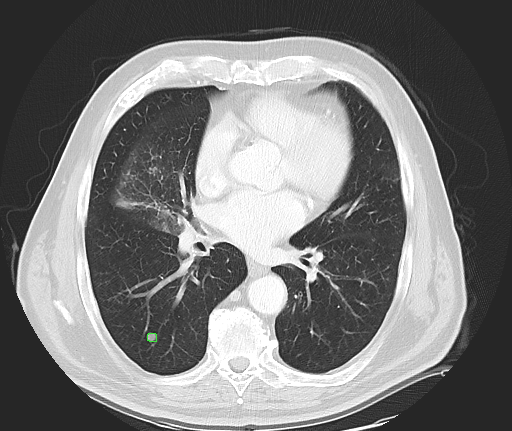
Chest CT, axial image, lung window (level -500, width 1500 HU).
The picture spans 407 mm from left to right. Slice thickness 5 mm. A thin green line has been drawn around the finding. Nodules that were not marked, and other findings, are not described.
This slice shows a nodule of about 0.7 x 0.6 cm in the right lung, posteriorly, away from the chest wall.